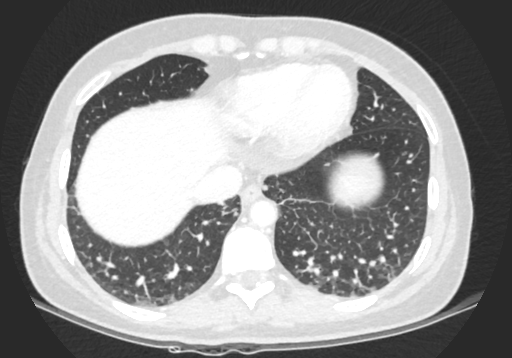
CT of the chest, contrast-enhanced, axial image, lung window settings.
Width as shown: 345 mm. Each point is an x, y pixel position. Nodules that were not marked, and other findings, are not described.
Description: There are two pulmonary nodules on this slice. (1) 0.2 x 0.2 cm nodule, at (236, 214). (2) Nodule, 0.4 x 0.3 cm, at (265, 188).
IMPRESSION: Two pulmonary nodules, the largest 0.4 cm on this slice.